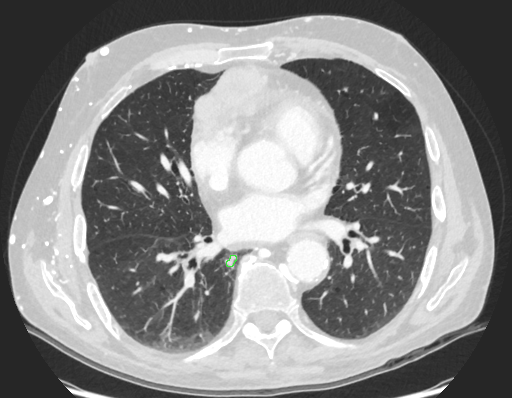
CT of the lungs, contrast-enhanced, axial image, lung window.
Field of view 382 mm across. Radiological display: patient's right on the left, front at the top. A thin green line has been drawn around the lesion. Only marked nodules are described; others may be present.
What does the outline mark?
Solid nodule in the right lung, about 0.8 x 0.4 cm.